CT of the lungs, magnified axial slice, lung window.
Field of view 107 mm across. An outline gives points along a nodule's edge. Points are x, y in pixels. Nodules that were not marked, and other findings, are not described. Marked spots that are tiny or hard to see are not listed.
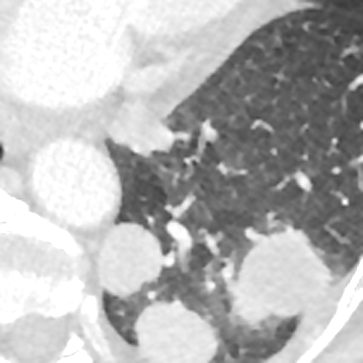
{"findings": "This slice shows at least three lesions. (1) Solid nodule, 22 x 20 mm, outline 146,227 125,224 110,228 105,235 98,275 106,290 118,295 130,295 159,275 164,263 164,250 159,237. (2) 19 x 15 mm solid nodule, outline 115,117 111,136 126,143 137,154 160,152 171,146 168,134 144,103 129,103. (3) 31 x 27 mm solid mass, outline 291,229 268,232 258,240 241,266 241,278 234,290 234,308 242,319 254,326 259,326 270,317 297,314 331,285 331,278 321,258 303,236.", "impression": "Multiple pulmonary lesions, up to 31 mm here."}